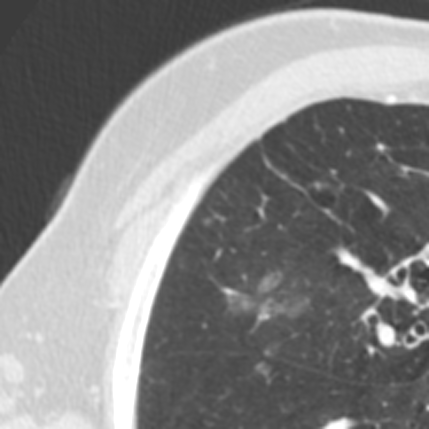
Thoracic CT, six magnified axial slices from top to bottom, lung window (level -600, width 1600 HU).
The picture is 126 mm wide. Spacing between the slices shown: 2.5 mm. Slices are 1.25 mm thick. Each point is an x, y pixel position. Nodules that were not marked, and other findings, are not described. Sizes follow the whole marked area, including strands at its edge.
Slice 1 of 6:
This slice shows a subsolid nodule of about 2.2 x 1.4 cm in the lung.
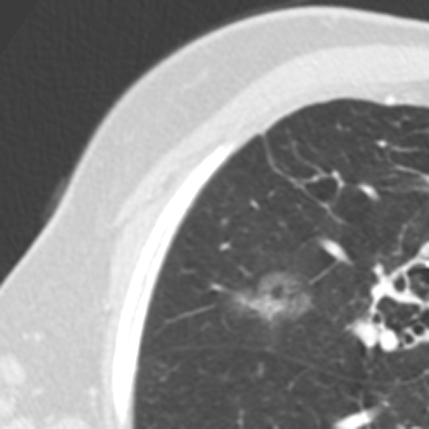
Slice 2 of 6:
The nodule measures about 2.4 x 1.5 cm here.
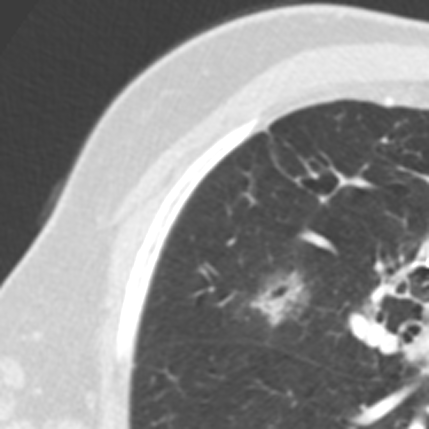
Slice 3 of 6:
The nodule measures about 1.8 x 1.7 cm here.
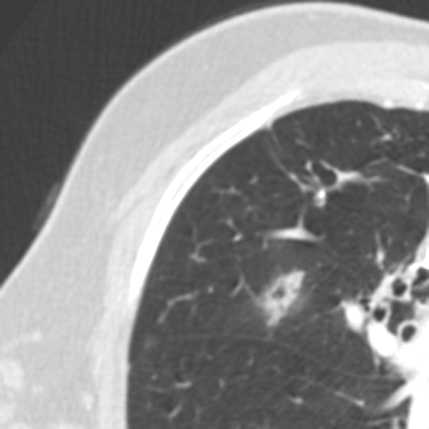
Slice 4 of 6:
It measures about 2.0 x 1.1 cm on this slice.
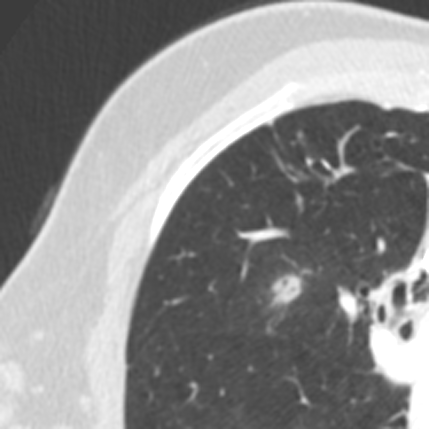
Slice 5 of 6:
The nodule measures about 1.2 x 0.9 cm here. It is larger on the slices above.
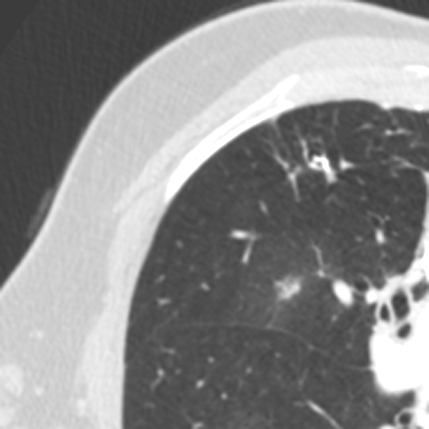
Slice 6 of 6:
At this level it is about 1.0 x 0.8 cm. It is larger on the slices above. Position: (290, 286).
Impression: Subsolid nodule in the lung, up to 2.4 cm on these images.